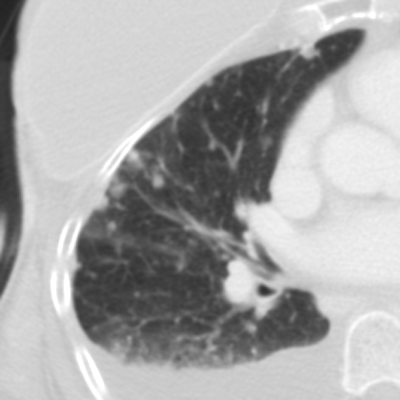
Thoracic CT, enlarged axial slice, lung window.
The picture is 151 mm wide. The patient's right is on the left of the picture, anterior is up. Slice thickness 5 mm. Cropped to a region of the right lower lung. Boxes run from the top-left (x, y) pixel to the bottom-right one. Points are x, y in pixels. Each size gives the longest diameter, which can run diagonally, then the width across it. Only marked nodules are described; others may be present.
Findings: This slice shows five pulmonary nodules. (1) Lung nodule, 5 x 2 mm, in the right lung, peripheral, at (112, 224). (2) Solid lesion, 10 x 9 mm, in the right lower zone, within (127, 151) to (152, 171). (3) 8 x 5 mm lung nodule in the right lung, within (154, 169) to (164, 190). (4) Lung nodule, 3 mm, in the right lung, abutting the pleura, within (207, 79) to (214, 85). (5) Lung nodule, 7 x 5 mm, in the right lung, in contact with the chest wall pleura, within (302, 47) to (320, 60).
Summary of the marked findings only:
Multiple pulmonary nodules, up to 10 mm here.